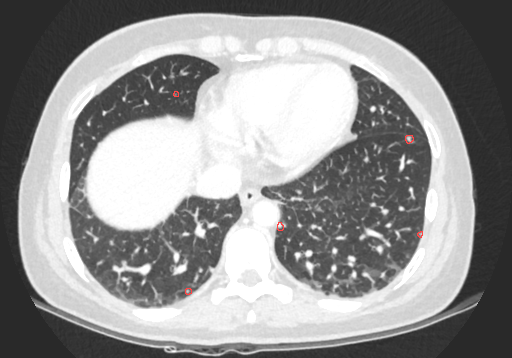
Chest CT, contrast-enhanced, axial image, lung window.
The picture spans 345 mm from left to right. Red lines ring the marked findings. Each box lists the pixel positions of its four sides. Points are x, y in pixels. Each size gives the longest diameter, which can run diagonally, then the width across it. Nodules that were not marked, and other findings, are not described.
On this image: This slice shows five pulmonary nodules. (1) 0.3 x 0.2 cm nodule in the right basal zone, anterior, away from the chest wall, at (176, 94). (2) 0.3 x 0.3 cm nodule in the right basal zone, posterior, at (188, 291). (3) Nodule, 0.4 x 0.3 cm, in the basal zone of the left lung, at (280, 227). (4) Nodule, 0.5 x 0.4 cm, in the left basal zone, peripheral, within left=406, top=136, right=412, bottom=142. (5) Nodule, 0.3 x 0.2 cm, in the basal zone of the left lung, posteriorly, at (419, 234).
Conclusion: Five pulmonary nodules in both lungs, the largest 0.5 cm on this slice.